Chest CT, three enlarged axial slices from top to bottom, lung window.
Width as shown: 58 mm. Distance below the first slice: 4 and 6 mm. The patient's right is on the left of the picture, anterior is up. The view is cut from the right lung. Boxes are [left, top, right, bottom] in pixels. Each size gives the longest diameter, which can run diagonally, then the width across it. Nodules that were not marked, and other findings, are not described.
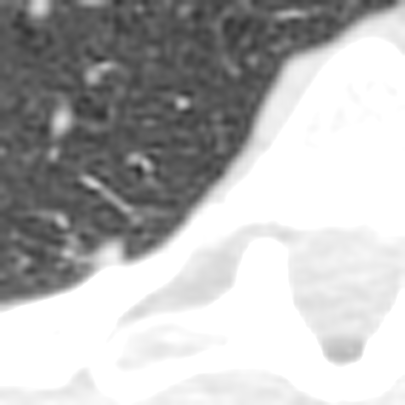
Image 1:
This slice shows a solid pulmonary nodule of about 6 x 3 mm in the right lung. It lies within [97, 240, 124, 270].
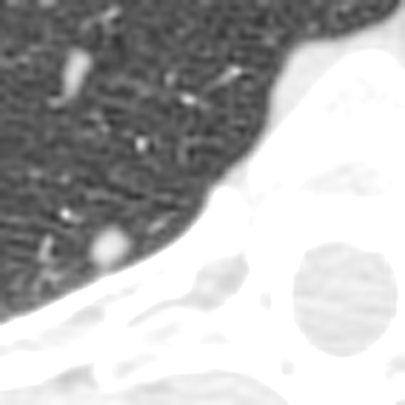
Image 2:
Solid pulmonary nodule in the right lung, about 7 mm. Position: [91, 228, 134, 271].
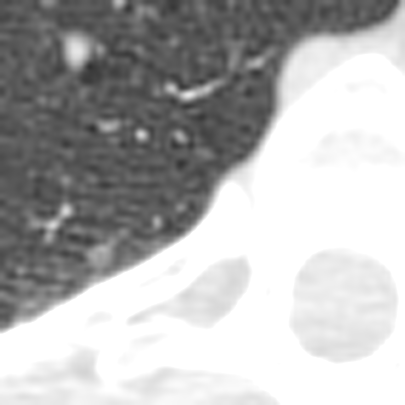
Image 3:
Solid pulmonary nodule in the right lung, about 4 mm. It is larger on the slices above. It lies within [88, 245, 113, 273].
IMPRESSION: Solid pulmonary nodule in the right lung. It has a volume of about 150 mm³ and a craniocaudal extent of 7 mm.